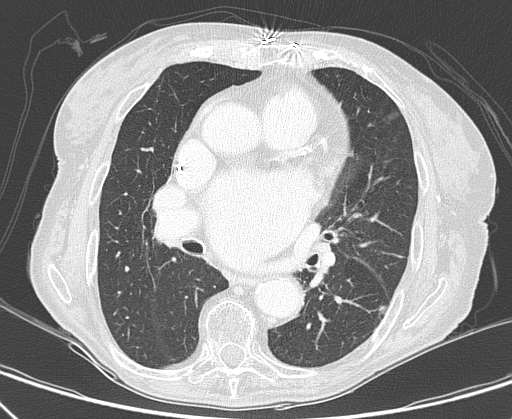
Chest CT, series of four axial images, cranial to caudal, lung window settings.
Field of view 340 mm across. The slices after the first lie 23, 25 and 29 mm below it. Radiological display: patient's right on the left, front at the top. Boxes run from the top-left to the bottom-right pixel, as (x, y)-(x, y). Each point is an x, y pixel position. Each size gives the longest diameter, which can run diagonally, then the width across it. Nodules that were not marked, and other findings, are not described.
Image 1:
A solid nodule is seen in the left mid zone, posteriorly; it measures about 6 by 4 mm on this slice. This slice passes near its lower edge. Position: (383, 309).
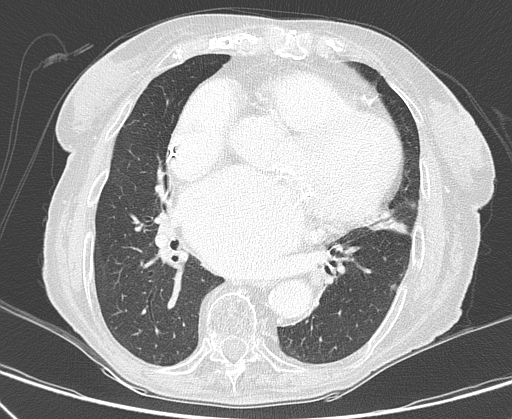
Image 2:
This slice shows a solid nodule of about 5 mm in the left lung, posterior. It is larger on the slices below. Location on the image: (390, 283)-(396, 290).
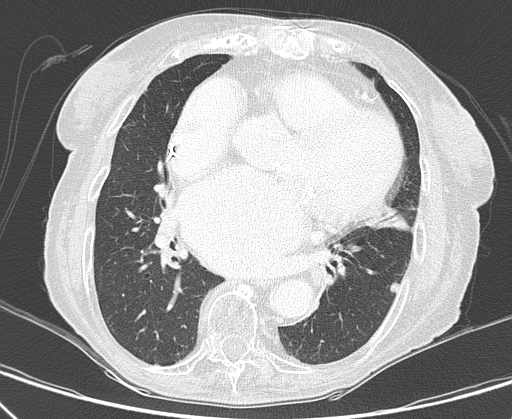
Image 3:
A solid nodule is seen in the left lung, posterior, against the costal pleura; it measures about 8 mm on this slice. Position: (390, 283)-(399, 293).
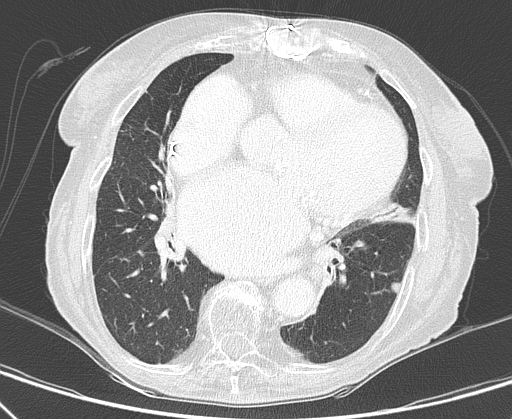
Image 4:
There is a solid nodule in the left lung, posteriorly, in contact with the chest wall pleura, measuring about 8 by 6 mm. It is dense throughout, with no ground-glass part. Location on the image: (392, 282)-(400, 292).
Impression: Multiple pulmonary nodules in the left lung.